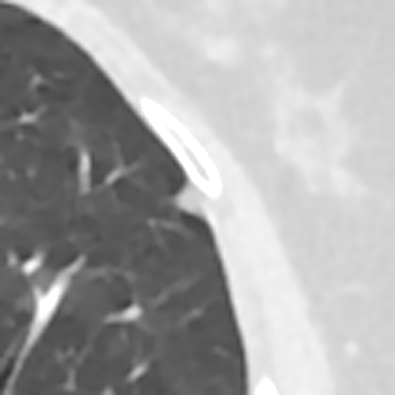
CT of the chest, axial image, magnified, lung window (level -600, width 1500 HU).
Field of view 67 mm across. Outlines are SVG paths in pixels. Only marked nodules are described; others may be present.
{"findings": "Nodule in the lung, against the costal pleura, about 6 by 4 mm.", "position": "Its outline runs through M186 185L177 197L178 206L193 217H204L198 193Z.", "impression": "6 mm nodule in the lung."}